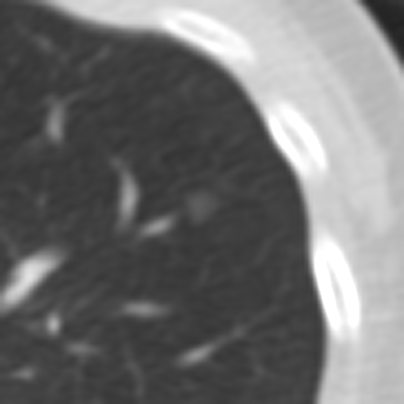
CT of the lungs, axial image, magnified, lung window settings.
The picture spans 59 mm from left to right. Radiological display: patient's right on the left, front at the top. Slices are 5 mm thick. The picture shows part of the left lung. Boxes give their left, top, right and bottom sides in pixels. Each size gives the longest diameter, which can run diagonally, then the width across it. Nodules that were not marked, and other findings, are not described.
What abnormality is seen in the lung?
There is a lung nodule in the left lung, measuring about 0.5 x 0.4 cm.
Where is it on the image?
Position: left=186, top=195, right=221, bottom=224.